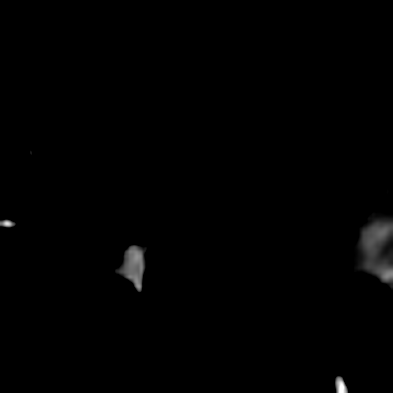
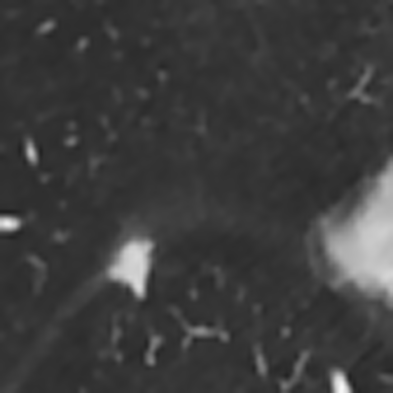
Thoracic CT, transverse slice, magnified, shown in a soft-tissue window and a lung window.
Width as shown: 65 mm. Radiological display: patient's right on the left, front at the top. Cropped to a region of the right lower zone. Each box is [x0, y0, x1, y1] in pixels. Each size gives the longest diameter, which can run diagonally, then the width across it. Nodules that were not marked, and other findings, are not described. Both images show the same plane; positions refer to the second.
There is a solid lung nodule in the lower zone of the right lung, away from the chest wall, measuring about 1.0 x 0.7 cm. Location on the image: [108, 239, 158, 298].